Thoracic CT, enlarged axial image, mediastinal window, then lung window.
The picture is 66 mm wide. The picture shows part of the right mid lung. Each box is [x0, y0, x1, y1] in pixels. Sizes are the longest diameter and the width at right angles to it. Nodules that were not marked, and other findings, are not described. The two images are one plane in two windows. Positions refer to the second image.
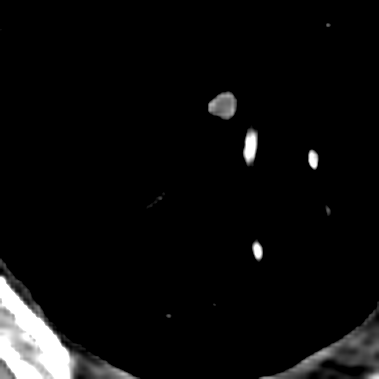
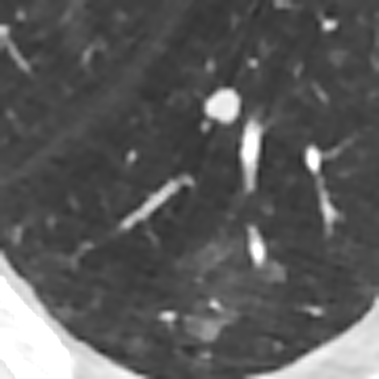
Findings: Solid nodule in the right mid zone, surrounded by aerated lung, about 7 mm. It is of uniform soft-tissue density and hides the vessels within it. Position: [206, 88, 243, 121].
Conclusion: Solid nodule in the right mid zone, 6 mm in average diameter.